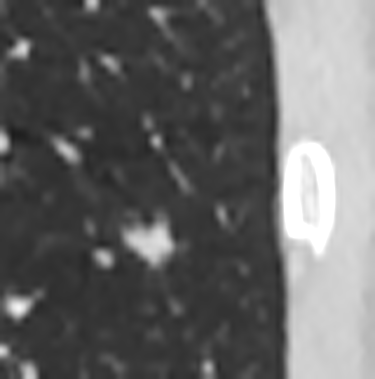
CT of the lungs, enlarged sagittal reconstruction, lung window (level -450, width 1500 HU).
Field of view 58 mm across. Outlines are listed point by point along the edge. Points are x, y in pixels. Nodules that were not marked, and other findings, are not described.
There is a nodule in the lung, measuring about 9 mm. Its edge follows (127, 229) (125, 242) (154, 265) (173, 261) (175, 219) (144, 218).